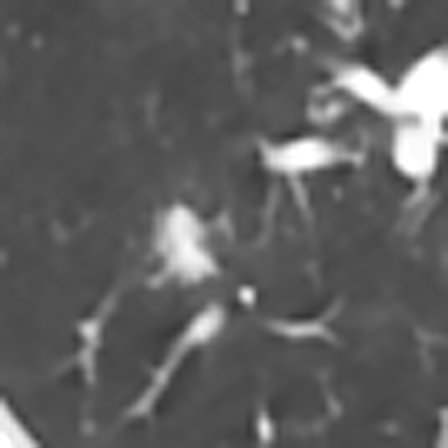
Thoracic CT, enlarged axial slice, lung window.
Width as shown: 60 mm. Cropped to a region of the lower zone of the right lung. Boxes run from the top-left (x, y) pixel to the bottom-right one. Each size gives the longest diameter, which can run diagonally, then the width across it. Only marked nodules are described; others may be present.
A solid nodule is seen in the lower zone of the right lung, surrounded by aerated lung; it measures about 11 x 9 mm on this slice. It lies within (154, 207) to (220, 286).